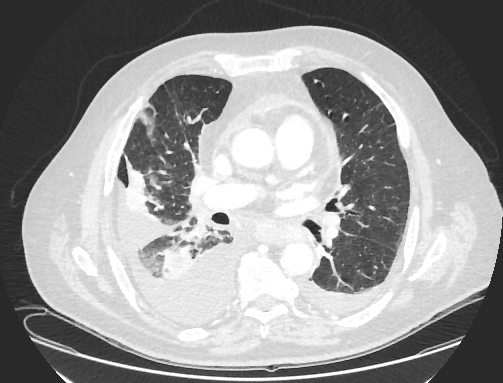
Thoracic CT with intravenous contrast, axial slice, lung window.
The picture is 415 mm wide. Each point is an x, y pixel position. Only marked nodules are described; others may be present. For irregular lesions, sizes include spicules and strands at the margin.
FINDINGS: This slice shows a solid mass of about 34 by 26 mm in the right lung, posteriorly. It is of uniform soft-tissue density and hides the vessels within it. Location on the image: (181, 261).